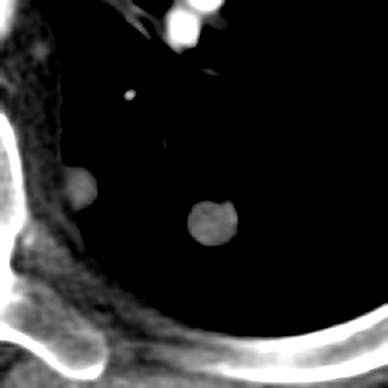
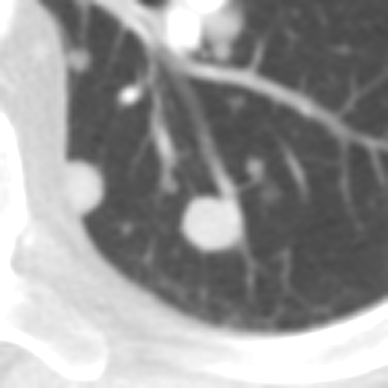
Chest CT, enlarged axial slice, shown in a soft-tissue window and a lung window.
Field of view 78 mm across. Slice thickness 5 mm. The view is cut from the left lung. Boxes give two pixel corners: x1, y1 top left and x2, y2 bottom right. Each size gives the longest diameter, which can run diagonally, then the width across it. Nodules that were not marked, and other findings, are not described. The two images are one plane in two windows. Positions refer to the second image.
Five nodules are seen on this slice. (1) Pulmonary nodule, 0.5 x 0.4 cm, in the left lung, within x1=74 y1=54 x2=90 y2=73. (2) Pulmonary nodule, 1.2 x 0.9 cm, in the left lung, against the mediastinum or hilum, within x1=62 y1=157 x2=106 y2=218. (3) 1.3 x 1.1 cm solid pulmonary nodule in the left lung, within x1=182 y1=198 x2=245 y2=251. (4) Pulmonary nodule, 0.5 x 0.3 cm, in the left lung, within x1=248 y1=161 x2=263 y2=184. (5) Pulmonary nodule, 0.4 x 0.4 cm, in the left lung, within x1=261 y1=186 x2=278 y2=205.